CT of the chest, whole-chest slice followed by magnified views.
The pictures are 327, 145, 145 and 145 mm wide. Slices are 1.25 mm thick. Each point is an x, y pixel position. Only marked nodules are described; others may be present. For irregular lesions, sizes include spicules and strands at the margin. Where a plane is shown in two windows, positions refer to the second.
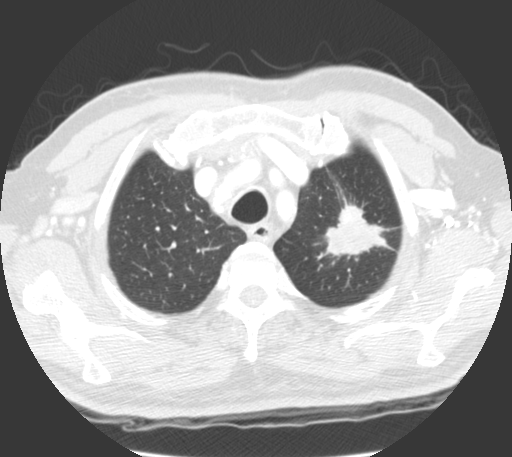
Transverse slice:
This slice shows a solid mass of about 43 by 35 mm in the left upper lobe. It lies at (353, 236).
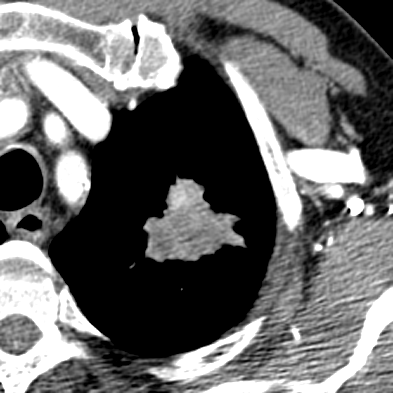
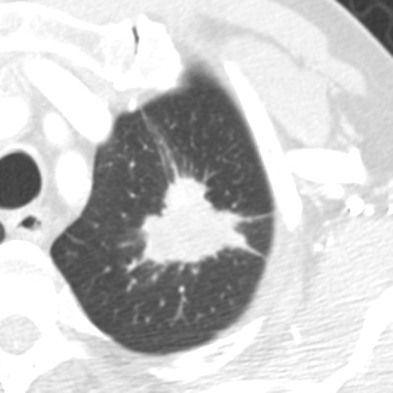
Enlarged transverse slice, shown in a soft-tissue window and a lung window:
This slice shows a lobulated or irregular solid mass of about 43 by 35 mm in the left upper lobe. It is of soft-tissue attenuation, about 60 HU.
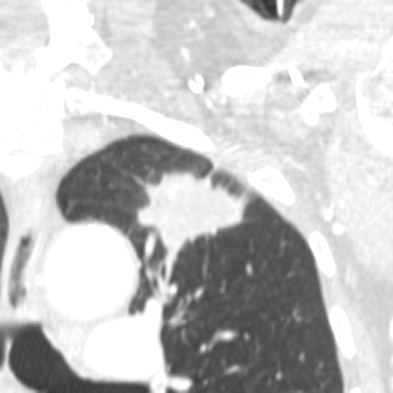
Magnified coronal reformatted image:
This plane shows a lobulated or irregular solid mass of about 40 by 35 mm in the left upper lobe.
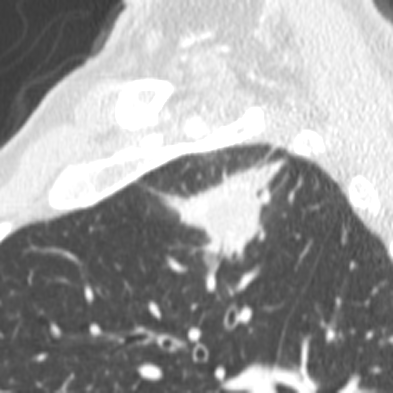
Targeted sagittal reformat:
Lobulated or irregular solid mass in the left upper lobe, about 44 by 36 mm.
Conclusion: Solid mass in the left upper lobe. It measures 43 by 35 mm on its widest slice and 38 mm from top to bottom, volume about 14 mL.